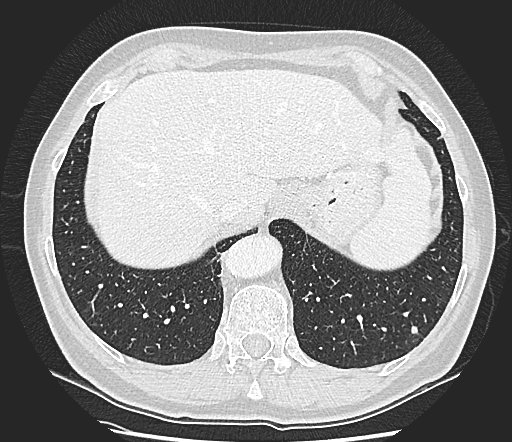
CT of the lungs with intravenous contrast, axial slice, lung window.
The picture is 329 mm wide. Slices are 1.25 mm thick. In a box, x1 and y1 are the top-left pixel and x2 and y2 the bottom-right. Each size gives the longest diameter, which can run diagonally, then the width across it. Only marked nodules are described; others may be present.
On this image: This slice shows a solid nodule of about 0.6 x 0.5 cm in the left lower lobe, posterior, peripheral. Position: x1=411 y1=325 x2=418 y2=333.
Summary: Left lower lobe: solid nodule, mean diameter 0.6 cm.